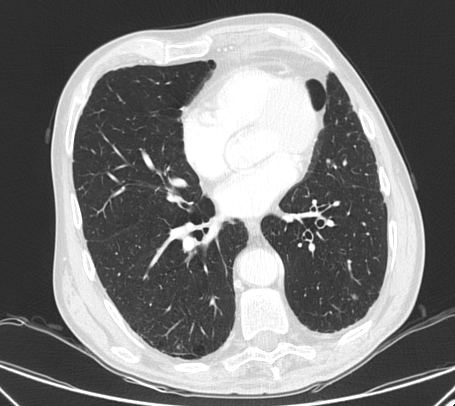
Chest CT with intravenous contrast, seven axial slices from top to bottom, lung window.
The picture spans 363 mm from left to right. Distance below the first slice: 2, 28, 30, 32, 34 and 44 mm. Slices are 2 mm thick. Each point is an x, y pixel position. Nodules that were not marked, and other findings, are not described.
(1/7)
There is a nodule in the right lung, posterior, measuring about 3 mm. This slice passes near its upper edge. Location on the image: (178, 347).
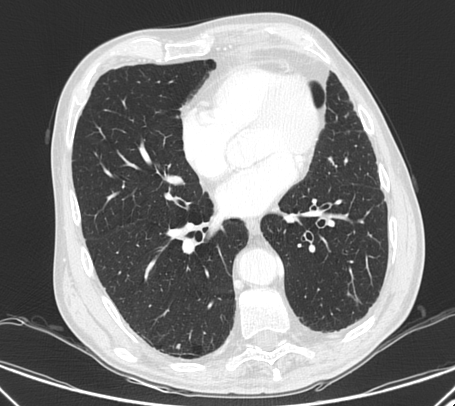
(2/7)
A nodule is seen in the right lung, posteriorly, close to the pleura; it measures about 5 mm on this slice. Distance to the pleura is about 6 mm. Position: (178, 346).
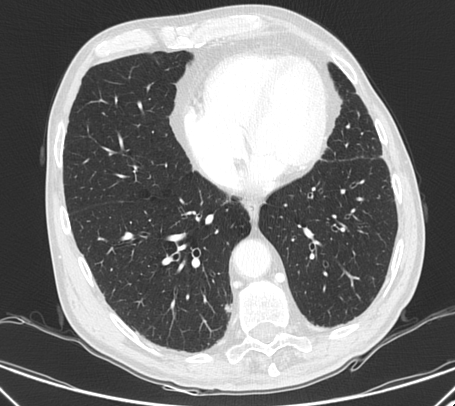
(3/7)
Nodule in the lung, posteriorly, about 7 mm. Position: (229, 307).
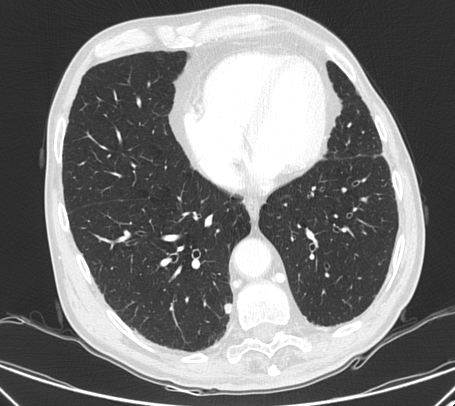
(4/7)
Nodule in the lung, posterior, about 8 x 6 mm. It lies at (228, 307).
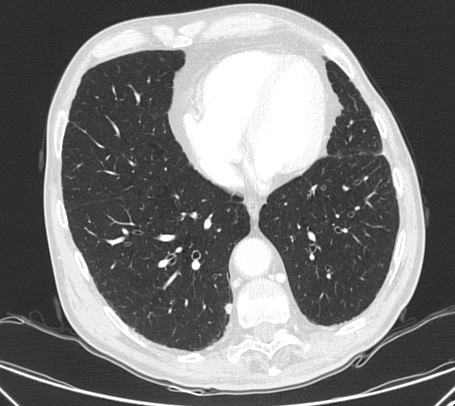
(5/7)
A nodule is seen in the lung, posteriorly; it measures about 8 x 6 mm on this slice. It lies at (229, 307).
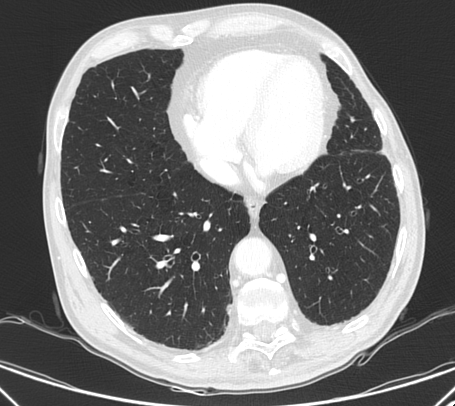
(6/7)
Nodule in the lung, posteriorly, about 8 x 4 mm. It lies at (229, 308).
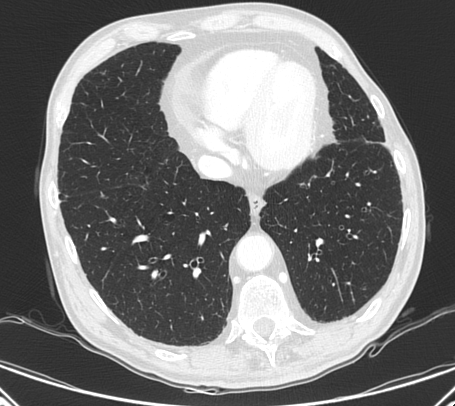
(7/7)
Nodule in the right lower zone, about 4 mm. It lies at (102, 195).
Impression: Multiple pulmonary nodules.